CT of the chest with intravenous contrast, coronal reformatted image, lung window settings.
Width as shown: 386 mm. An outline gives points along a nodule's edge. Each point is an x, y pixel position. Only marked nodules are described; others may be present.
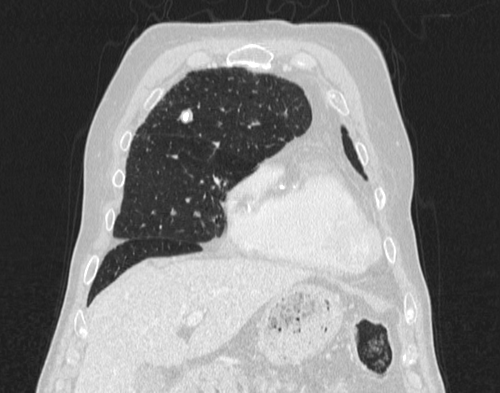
FINDINGS: A lung nodule is seen in the right upper lobe; it measures about 14 x 13 mm on this plane. Its edge follows 191,108 182,109 179,116 181,122 192,122 193,121 193,113.
Conclusion: 14 mm lung nodule in the right upper lobe.